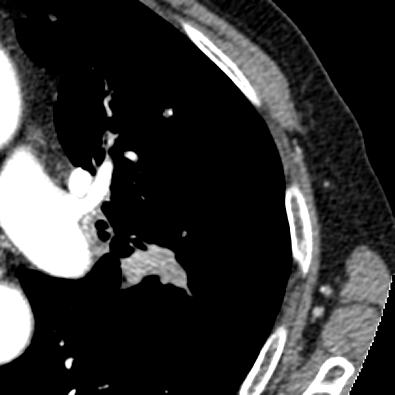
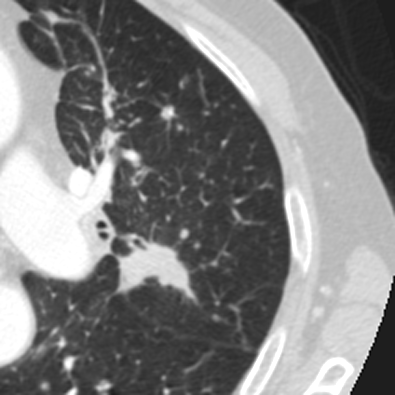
Chest CT, targeted axial slice, shown in a soft-tissue window and a lung window.
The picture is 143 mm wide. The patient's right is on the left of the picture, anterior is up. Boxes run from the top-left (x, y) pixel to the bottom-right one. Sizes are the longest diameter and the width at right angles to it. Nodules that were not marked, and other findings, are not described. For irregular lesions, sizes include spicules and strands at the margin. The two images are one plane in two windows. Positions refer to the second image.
Description: This slice shows at least three lesions. (1) Nodule, 5 mm, surrounded by aerated lung, within (39, 382) to (51, 390). (2) 32 x 26 mm irregular mass or group of merging nodules, within (114, 241) to (196, 299). (3) 5 mm nodule, within (162, 108) to (174, 120).
Conclusion: Multiple pulmonary lesions, up to 32 mm here.